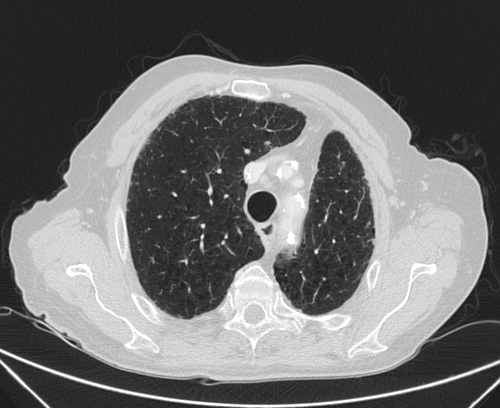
Thoracic CT, series of seven axial images, cranial to caudal, lung window (level -450, width 1500 HU).
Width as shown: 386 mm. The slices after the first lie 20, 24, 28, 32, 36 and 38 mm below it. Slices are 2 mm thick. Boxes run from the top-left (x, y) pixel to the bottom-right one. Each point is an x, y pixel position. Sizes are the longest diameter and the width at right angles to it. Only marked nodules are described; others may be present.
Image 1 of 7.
No nodule is marked on this slice.
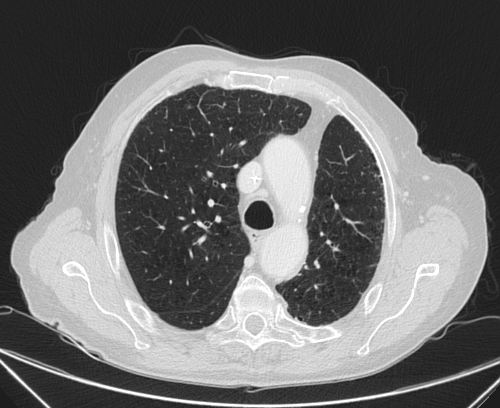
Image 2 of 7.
There is a nodule in the right upper lobe, anterior, measuring about 4 mm. This slice passes near its upper edge. It lies at (189, 106).
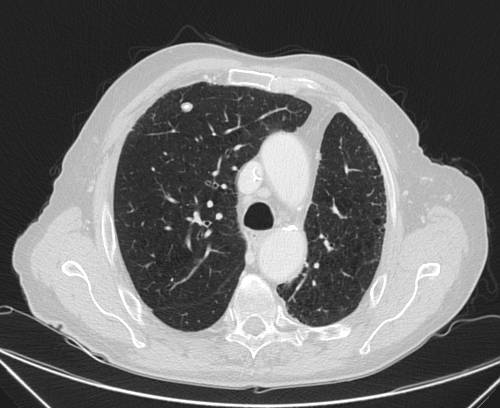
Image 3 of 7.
This slice shows a nodule of about 11 by 9 mm in the right upper lobe, anterior. Position: (181, 102) to (194, 112).
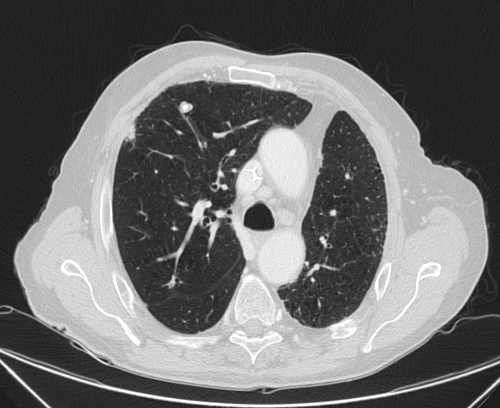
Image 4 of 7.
This slice shows three pulmonary nodules. (1) Solid nodule, 18 by 9 mm, in the right upper lobe, anterior, abutting the pleura, within (125, 121) to (136, 142). (2) 12 by 7 mm solid nodule in the right upper lung, posteriorly, within (167, 276) to (176, 290). (3) Nodule, 12 by 10 mm, in the right upper lobe, anterior, within (179, 101) to (193, 113).
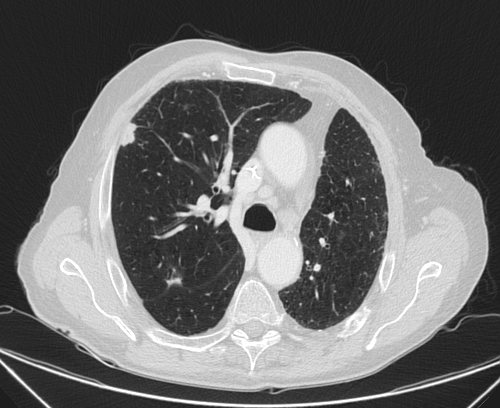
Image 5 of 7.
This slice shows two pulmonary nodules. (1) Solid nodule, 20 by 10 mm, in the right upper lobe, anterior, in contact with the chest wall pleura, within (122, 124) to (135, 147). (2) Solid nodule, 13 by 8 mm, in the right upper zone, posteriorly, within (166, 276) to (181, 287).
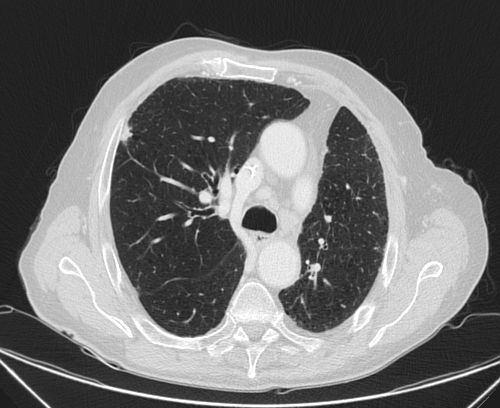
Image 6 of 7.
A solid nodule is seen in the right upper lobe, anterior; it measures about 13 by 8 mm on this slice. Position: (121, 124) to (131, 140).
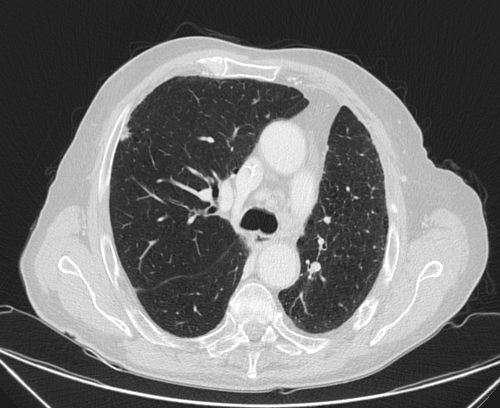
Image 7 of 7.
There is a solid nodule in the right upper lobe, anteriorly, measuring about 13 by 7 mm. It is larger on the slices above. Position: (121, 126) to (130, 141).
Summary: These slices show three nodules in the right lung.